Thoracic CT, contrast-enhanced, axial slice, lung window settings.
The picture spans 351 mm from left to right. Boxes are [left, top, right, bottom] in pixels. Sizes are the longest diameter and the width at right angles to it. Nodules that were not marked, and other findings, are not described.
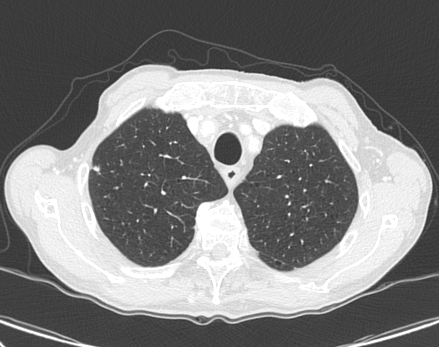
- Findings: Ovoid nodule in the right upper zone, against the costal pleura, about 7 x 5 mm.
- Position: Its bounding box is [92, 166, 100, 172].